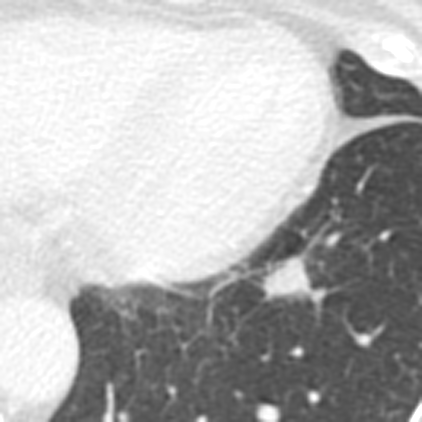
CT of the chest, targeted transverse slice, lung window settings.
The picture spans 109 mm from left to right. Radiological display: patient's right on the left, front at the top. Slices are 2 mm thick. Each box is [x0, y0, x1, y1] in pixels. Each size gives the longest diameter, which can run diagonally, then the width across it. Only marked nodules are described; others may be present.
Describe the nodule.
There is a solid nodule in the lung, measuring about 1.3 x 1.2 cm.
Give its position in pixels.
It lies within [265, 259, 310, 299].